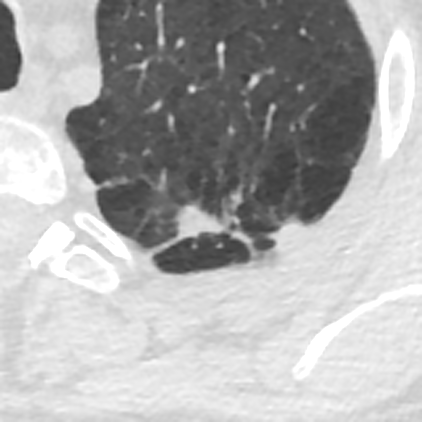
CT of the chest, eight magnified axial slices from top to bottom, lung window.
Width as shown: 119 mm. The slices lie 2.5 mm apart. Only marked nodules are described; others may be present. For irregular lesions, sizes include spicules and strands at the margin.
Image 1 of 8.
This slice shows a solid mass of about 1.3 x 1.0 cm in the lung. It is larger on the slices below.
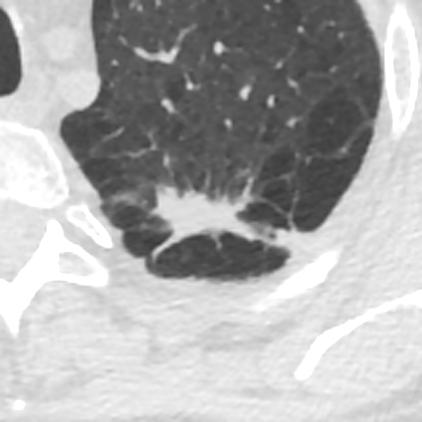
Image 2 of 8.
At this level it is about 3.0 x 1.7 cm.
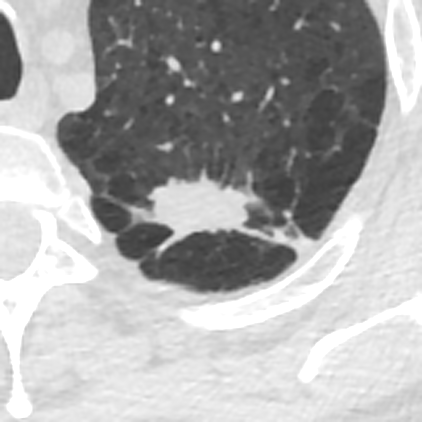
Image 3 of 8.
At this level it is about 2.8 x 1.8 cm.
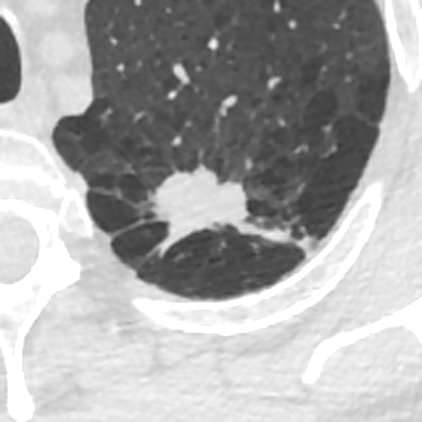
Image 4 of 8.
About 4.0 x 2.4 cm here. It is dense throughout, with no ground-glass part.
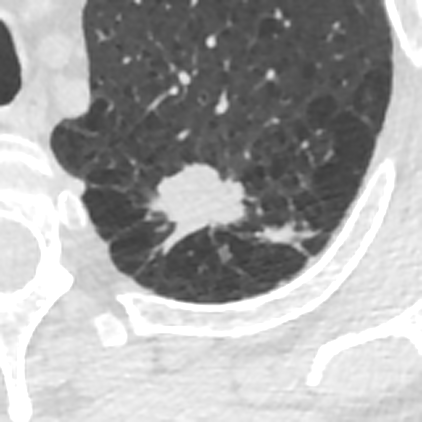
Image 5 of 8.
About 2.9 x 1.9 cm here.
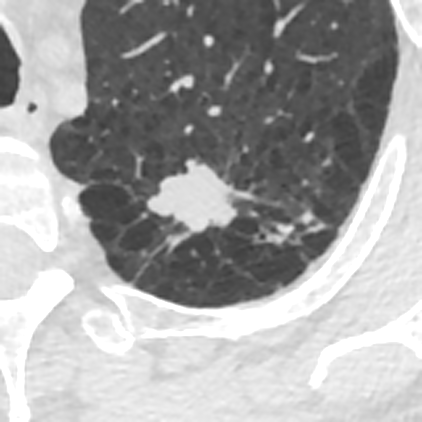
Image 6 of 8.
About 2.5 x 2.0 cm here.
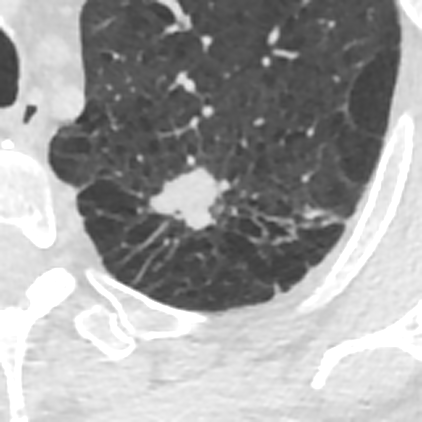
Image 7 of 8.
At this level it is about 1.9 x 1.7 cm. This slice passes near its lower edge.
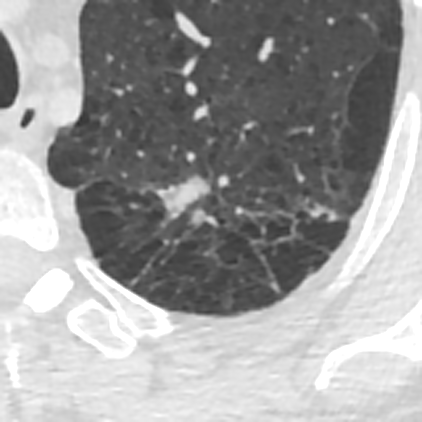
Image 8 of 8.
It measures about 1.4 x 1.0 cm on this slice. It is larger on the slices above.
IMPRESSION: Solid mass in the lung. It measures 4.0 x 2.4 cm on its widest slice and 20 mm from top to bottom, volume about 5.4 mL.